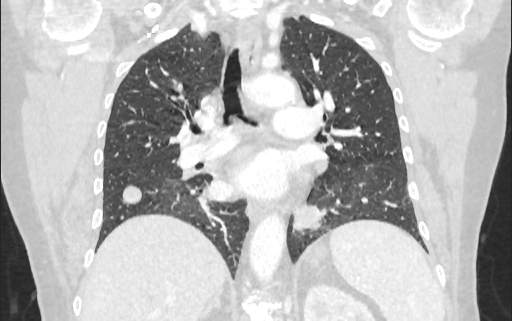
CT of the lungs, contrast-enhanced, coronal reformatted image, lung window.
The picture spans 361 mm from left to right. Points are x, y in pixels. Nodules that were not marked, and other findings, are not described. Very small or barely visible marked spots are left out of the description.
On this image: This plane shows at least two nodules. (1) Pulmonary nodule, 14 x 13 mm, in the lower zone of the right lung, at (132, 194). (2) Solid pulmonary nodule, 22 x 17 mm, in the left lower lobe, at (310, 215).
IMPRESSION: Multiple pulmonary nodules in both lungs, up to 22 mm here.